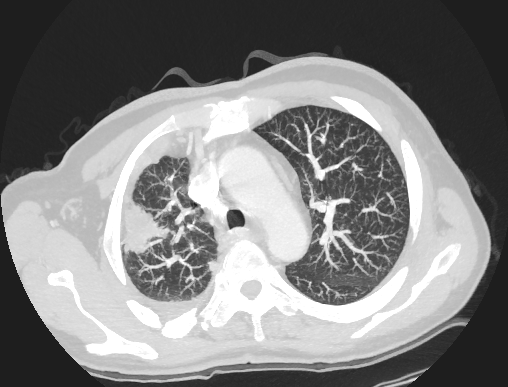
Thoracic CT, contrast-enhanced, axial maximum intensity projection, 10 mm slab, lung window (level -450, width 1500 HU).
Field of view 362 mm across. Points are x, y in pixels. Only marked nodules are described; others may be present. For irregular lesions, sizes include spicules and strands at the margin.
{"findings": "At least two lesions are seen on this projection. (1) Irregular mass or group of merging nodules, 51 x 40 mm, in the right upper lobe, at (141, 228). (2) 13 x 8 mm solid nodule in the mid zone of the right lung, posteriorly, at (213, 265).", "impression": "Multiple pulmonary lesions in the right lung, up to 51 mm here."}